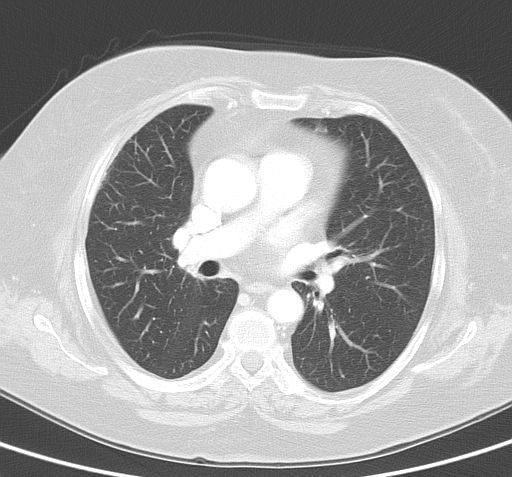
CT of the chest, series of six axial images, cranial to caudal, lung window settings.
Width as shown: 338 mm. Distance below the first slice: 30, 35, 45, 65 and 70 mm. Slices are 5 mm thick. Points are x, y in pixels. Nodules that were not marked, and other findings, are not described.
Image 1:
No nodule is recorded at this level.
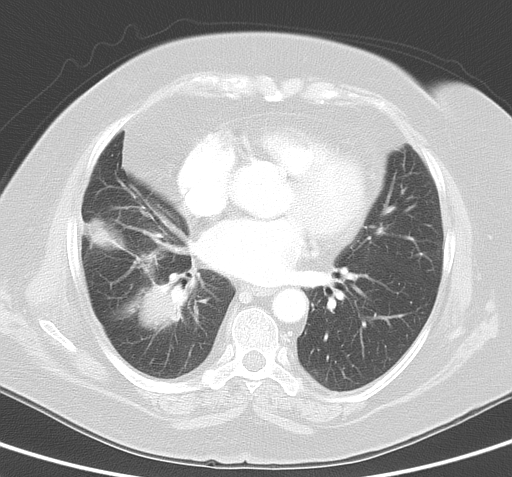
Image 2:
There are two pulmonary nodules on this slice. (1) 32 by 16 mm solid lesion in the right lung, at (103, 233). (2) Solid lung mass, 29 by 24 mm, in the right mid zone, posteriorly, at (159, 307).
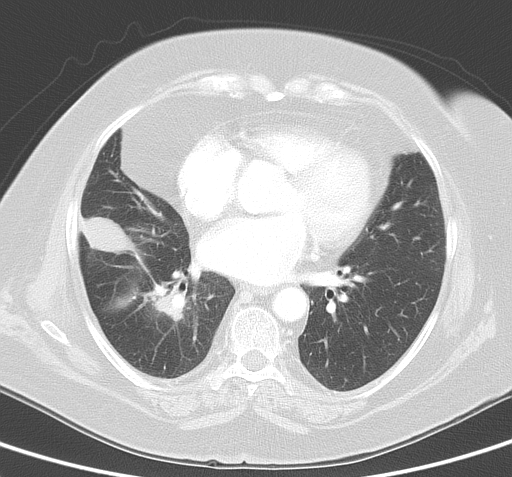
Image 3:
Two lesions are seen on this slice. (1) Solid lesion, 38 by 21 mm, in the right lung, at (101, 234). (2) Solid lung mass, 22 by 21 mm, in the mid zone of the right lung, posteriorly, at (173, 303).
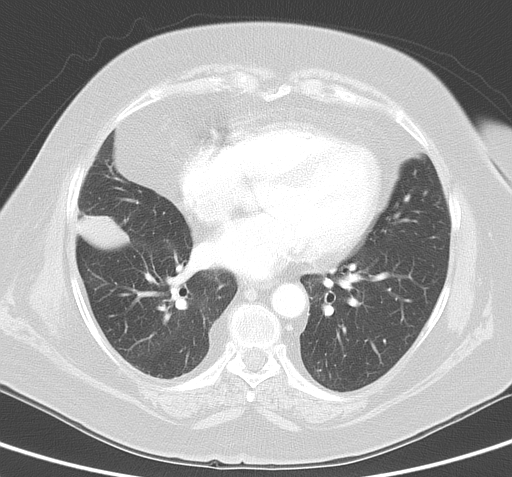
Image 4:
A solid lesion is seen in the right lung; it measures about 37 by 22 mm on this slice. It is dense throughout, with no ground-glass part. It lies at (101, 232).
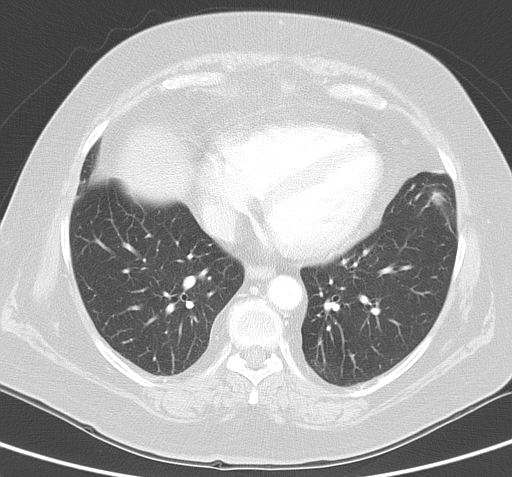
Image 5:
No marked nodule on this slice.
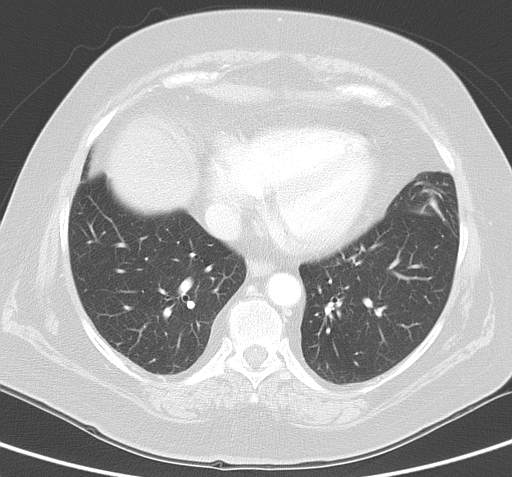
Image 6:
No marked nodule on this slice.
Impression: These slices show two lesions in the right lung.